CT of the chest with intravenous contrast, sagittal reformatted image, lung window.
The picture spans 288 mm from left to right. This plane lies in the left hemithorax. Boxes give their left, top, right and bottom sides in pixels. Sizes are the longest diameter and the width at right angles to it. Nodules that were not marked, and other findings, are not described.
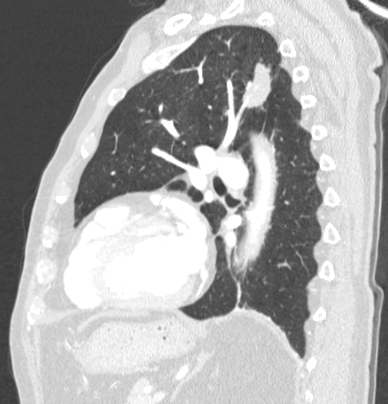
Solid mass in the left lung, posteriorly, about 3.4 x 1.7 cm. Location on the image: left=243, top=64, right=269, bottom=107.